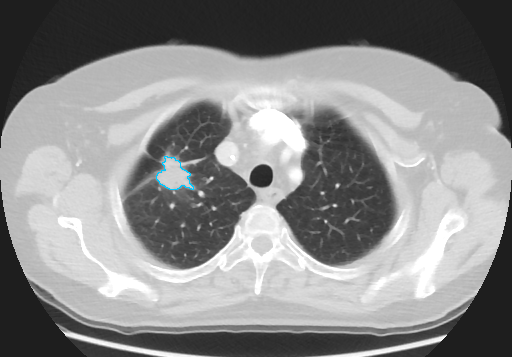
Thoracic CT with intravenous contrast, axial slice, lung window.
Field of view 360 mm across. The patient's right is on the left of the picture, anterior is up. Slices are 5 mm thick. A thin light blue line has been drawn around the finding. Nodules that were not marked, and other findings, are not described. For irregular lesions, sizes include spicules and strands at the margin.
On this image: Solid nodule in the upper zone of the right lung, about 29 x 19 mm. It is dense throughout, with no ground-glass part.